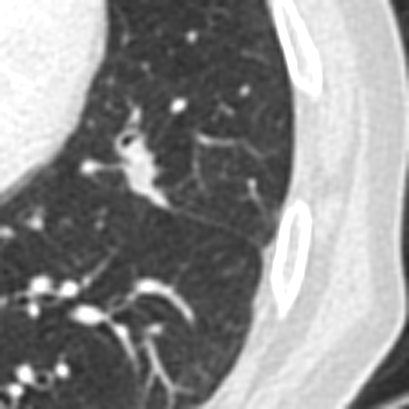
CT of the chest, targeted transverse slice, lung window (level -550, width 1400 HU).
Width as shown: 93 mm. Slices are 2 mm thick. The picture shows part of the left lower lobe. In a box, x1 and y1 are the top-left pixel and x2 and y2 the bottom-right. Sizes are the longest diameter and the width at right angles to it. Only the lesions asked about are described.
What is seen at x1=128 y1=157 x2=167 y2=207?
Solid pulmonary nodule in the left lower lobe, surrounded by aerated lung, about 13 by 8 mm.